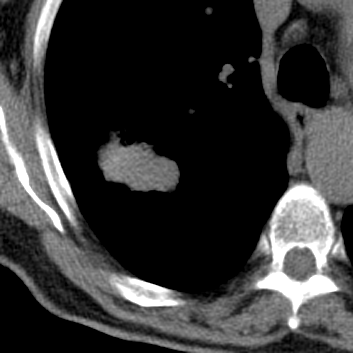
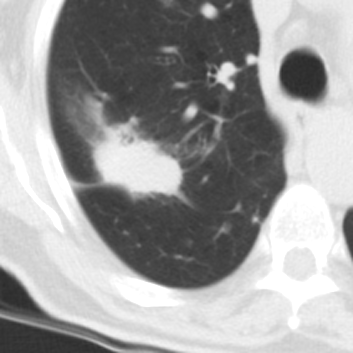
CT of the chest, magnified axial image, mediastinal window, then lung window.
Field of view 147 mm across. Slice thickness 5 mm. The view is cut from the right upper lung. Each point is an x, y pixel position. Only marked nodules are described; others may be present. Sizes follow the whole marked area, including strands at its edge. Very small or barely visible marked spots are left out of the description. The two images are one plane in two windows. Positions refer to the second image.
Description: This slice shows at least two lesions. (1) Group of merging nodules or irregular mass, 57 by 31 mm, in the upper zone of the right lung, close to the pleura, at (124, 160). (2) Pulmonary nodule, 3 mm, in the right lung, at (256, 219).
Conclusion: Multiple pulmonary lesions, up to 57 mm here.